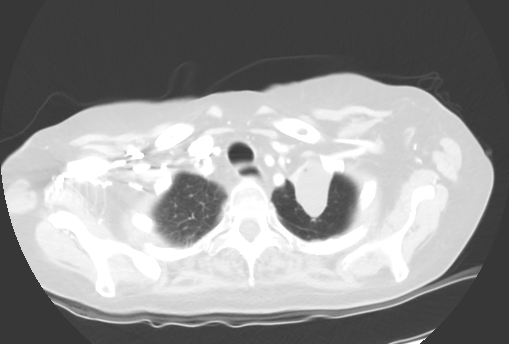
Chest CT, contrast-enhanced, axial image, lung window.
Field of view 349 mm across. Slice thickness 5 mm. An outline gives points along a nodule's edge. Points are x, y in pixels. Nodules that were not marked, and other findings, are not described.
On this image: Ovoid solid mass in the left lung, about 37 x 23 mm. It is of uniform soft-tissue density and hides the vessels within it. Outline: 319,163 313,163 308,167 308,170 301,175 297,185 297,201 312,216 316,216 324,208 326,200 326,191 331,178 331,174 324,170.